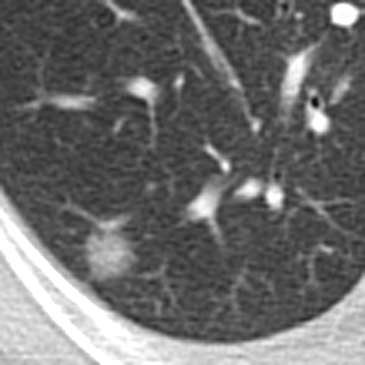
Thoracic CT, targeted axial slice, lung window settings.
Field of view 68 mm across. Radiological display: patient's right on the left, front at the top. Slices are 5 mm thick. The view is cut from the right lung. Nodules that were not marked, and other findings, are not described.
{"findings": "A solid pulmonary nodule is seen in the right lung; it measures about 1.1 x 1.1 cm on this slice."}